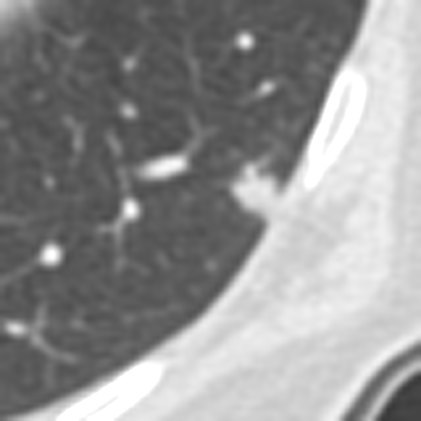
CT of the lungs, magnified transverse slice, lung window settings.
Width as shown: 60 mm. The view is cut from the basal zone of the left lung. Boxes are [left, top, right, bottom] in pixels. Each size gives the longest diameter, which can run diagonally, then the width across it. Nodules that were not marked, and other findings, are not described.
- Findings: This slice shows a solid pulmonary nodule of about 0.8 x 0.6 cm in the left basal lung.
- Position: Its bounding box is [232, 168, 278, 223].